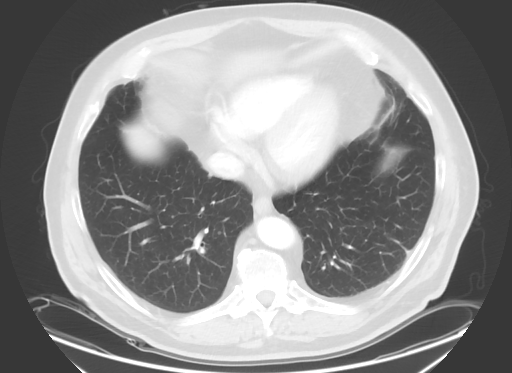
Thoracic CT with intravenous contrast, whole-chest slice followed by magnified views.
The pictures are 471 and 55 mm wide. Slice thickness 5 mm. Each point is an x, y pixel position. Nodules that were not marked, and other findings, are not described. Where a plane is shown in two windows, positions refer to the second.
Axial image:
This slice shows a pulmonary nodule of about 4 mm in the right lower lobe, away from the chest wall. Position: (219, 233).
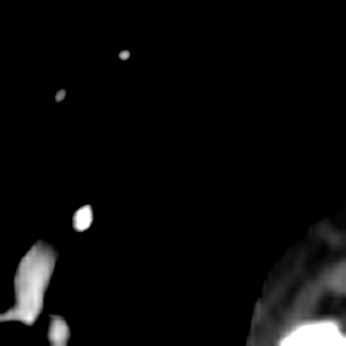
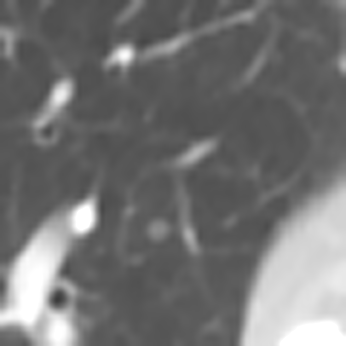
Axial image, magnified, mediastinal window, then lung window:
This slice shows a pulmonary nodule of about 4 mm in the right lower lobe, surrounded by aerated lung. It lies at (161, 235).
Impression: Pulmonary nodule in the right lower lobe, up to 4 mm on these images.